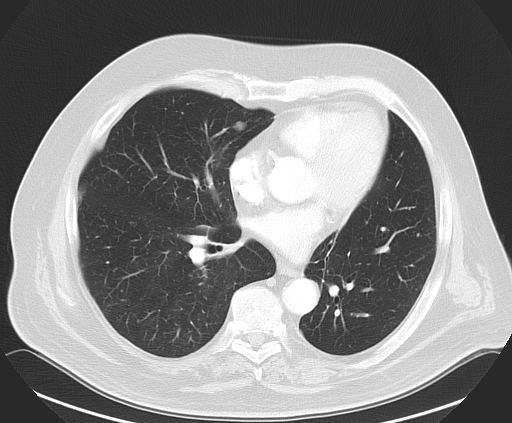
CT of the chest, axial image at the level of the middle lung zones, lung window (level -550, width 1400 HU).
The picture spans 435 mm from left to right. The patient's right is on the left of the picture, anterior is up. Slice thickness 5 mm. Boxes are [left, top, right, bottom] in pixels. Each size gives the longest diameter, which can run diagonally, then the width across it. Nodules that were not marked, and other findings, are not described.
Findings: This slice shows an oval nodule of about 13 by 10 mm in the right mid lung, anteriorly, away from the chest wall. Position: [233, 120, 247, 131].
IMPRESSION: Nodule in the right mid zone, 13 mm.